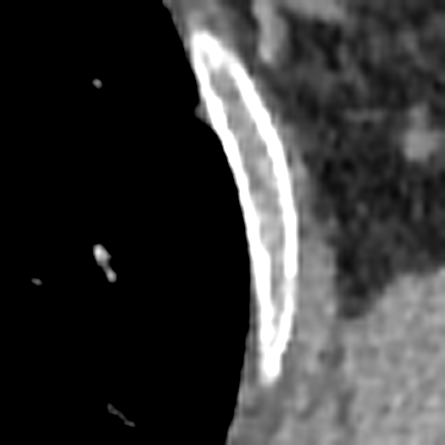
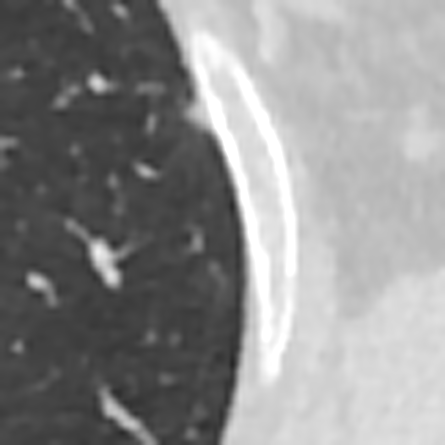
CT of the chest, multiplanar views of a nodule.
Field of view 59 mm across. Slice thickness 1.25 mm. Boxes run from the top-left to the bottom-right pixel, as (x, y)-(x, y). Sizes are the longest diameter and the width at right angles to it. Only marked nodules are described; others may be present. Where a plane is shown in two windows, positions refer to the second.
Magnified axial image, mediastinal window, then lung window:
Nodule in the lung, abutting the pleura, about 0.6 x 0.4 cm. It lies within (182, 96)-(213, 136).
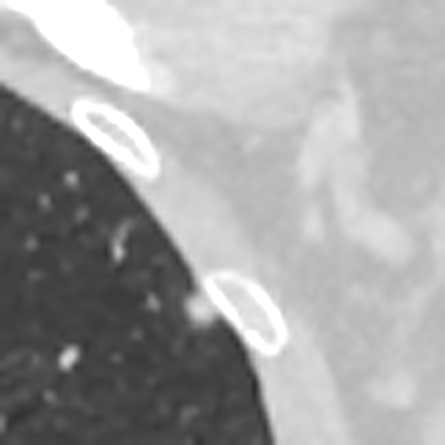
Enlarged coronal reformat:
Nodule in the lung, about 0.4 x 0.4 cm. Location on the image: (191, 294)-(214, 323).
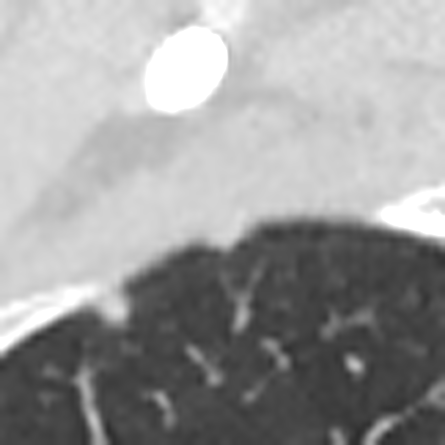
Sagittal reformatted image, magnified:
There is a nodule in the lung, measuring about 0.4 x 0.4 cm. Location on the image: (104, 294)-(131, 323).
Summary: Nodule in the lung. It has a volume of about 41 mm³ and a craniocaudal extent of 4 mm.